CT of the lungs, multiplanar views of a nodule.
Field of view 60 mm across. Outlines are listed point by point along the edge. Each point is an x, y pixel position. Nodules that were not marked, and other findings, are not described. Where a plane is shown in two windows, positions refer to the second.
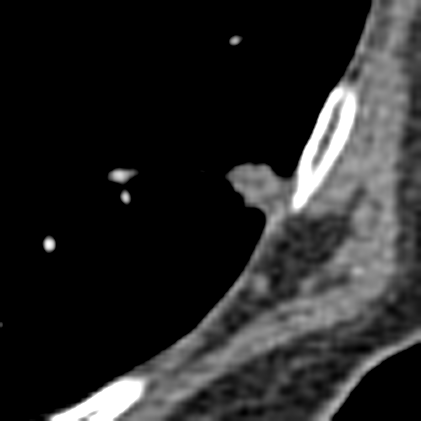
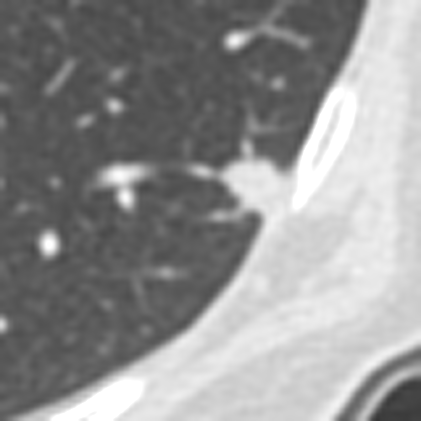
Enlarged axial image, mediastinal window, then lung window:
A solid nodule is seen in the lung, abutting the pleura; it measures about 1.0 x 0.9 cm on this slice. Its edge follows (250, 153) (227, 164) (221, 180) (238, 203) (264, 220) (288, 171) (270, 153).
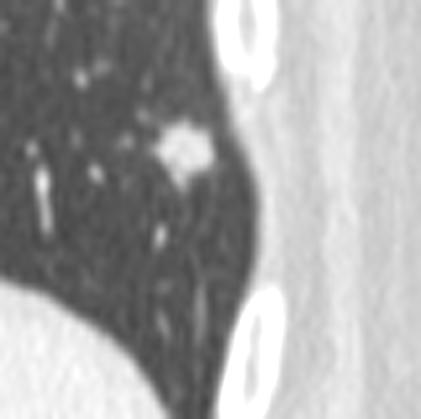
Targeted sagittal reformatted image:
Solid nodule in the lung, about 0.9 x 0.8 cm. Its outline runs through (158, 141) (158, 154) (172, 173) (208, 174) (216, 167) (214, 137) (206, 126) (172, 126).
IMPRESSION: Solid nodule in the lung. It measures 1.0 x 0.9 cm on its widest slice and 7 mm from top to bottom, volume about 320 mm³.